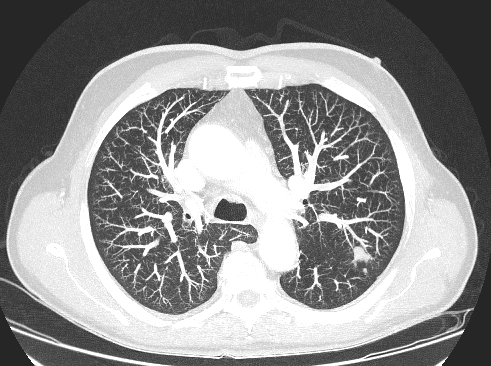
CT of the chest, 11 mm axial MIP, lung window.
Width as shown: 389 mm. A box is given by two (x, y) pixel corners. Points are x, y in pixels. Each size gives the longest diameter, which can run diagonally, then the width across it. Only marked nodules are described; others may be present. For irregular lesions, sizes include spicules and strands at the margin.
Description: Two nodules are seen on this projection. (1) Solid lung nodule, 17 by 16 mm, in the left lung, posteriorly, within (352, 246)-(371, 266). (2) Lung nodule, 5 by 3 mm, in the left lung, posterior, at (364, 270).
Conclusion: Two pulmonary nodules in the left lung, the largest 17 mm on this projection.